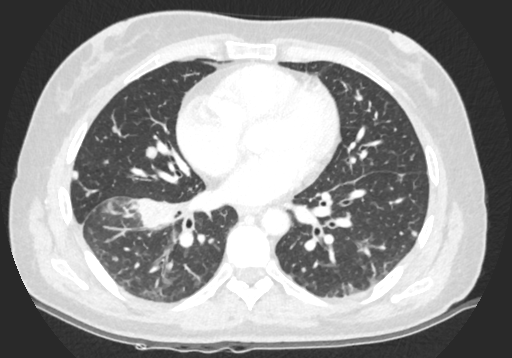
Thoracic CT with intravenous contrast, whole-chest slice followed by magnified views.
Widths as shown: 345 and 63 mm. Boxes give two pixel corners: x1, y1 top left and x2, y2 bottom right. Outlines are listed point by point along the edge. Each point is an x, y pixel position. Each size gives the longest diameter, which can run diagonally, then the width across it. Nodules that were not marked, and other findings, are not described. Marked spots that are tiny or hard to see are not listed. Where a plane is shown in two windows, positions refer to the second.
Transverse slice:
There are seven pulmonary lesions on this slice. (1) Nodule, 0.6 x 0.4 cm, in the right lung, abutting the pleura, at (75, 175). (2) Nodule, 0.5 x 0.4 cm, in the right lung, posterior, peripheral, within x1=112 y1=256 x2=118 y2=261. (3) 1.0 x 0.9 cm solid nodule in the right lung, surrounded by aerated lung, within x1=146 y1=146 x2=157 y2=160. (4) Solid lung mass, 3.6 x 2.4 cm, in the right lower lobe, within x1=137 y1=197 x2=188 y2=227. (5) 0.6 x 0.4 cm nodule in the right lung, posteriorly, within x1=208 y1=238 x2=214 y2=244. (6) Nodule, 0.4 x 0.3 cm, in the left lung, posterior, at (304, 269). (7) Nodule, 0.5 x 0.4 cm, in the left lung, posterior, abutting the pleura, within x1=411 y1=231 x2=417 y2=237.
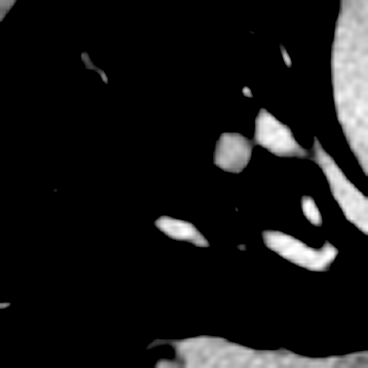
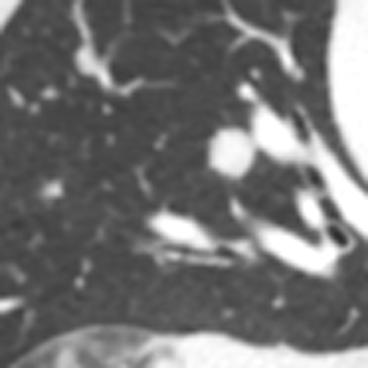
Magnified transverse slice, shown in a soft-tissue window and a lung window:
This slice shows a solid nodule of about 1.0 x 0.9 cm in the right lung, away from the chest wall. It is of uniform soft-tissue density and hides the vessels within it. Outline: 231,127 214,136 210,168 242,185 252,171 256,140 247,127.
Conclusion: Multiple pulmonary lesions in both lungs.